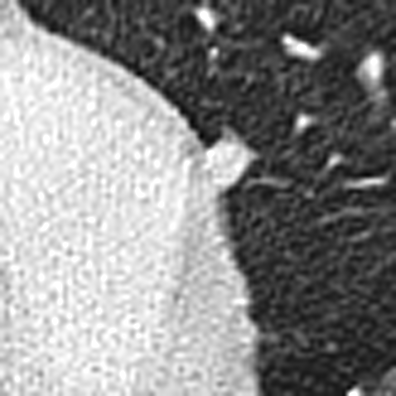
CT of the chest, targeted transverse slice, lung window settings.
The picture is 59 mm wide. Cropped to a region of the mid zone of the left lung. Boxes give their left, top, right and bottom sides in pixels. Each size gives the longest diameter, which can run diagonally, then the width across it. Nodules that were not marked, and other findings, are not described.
FINDINGS: Solid pulmonary nodule in the left mid lung, against the mediastinum or hilum, about 8 mm. It is dense throughout, with no ground-glass part. It lies within left=208, top=140, right=253, bottom=190.
Impression: Mid zone of the left lung: solid pulmonary nodule, 8 mm.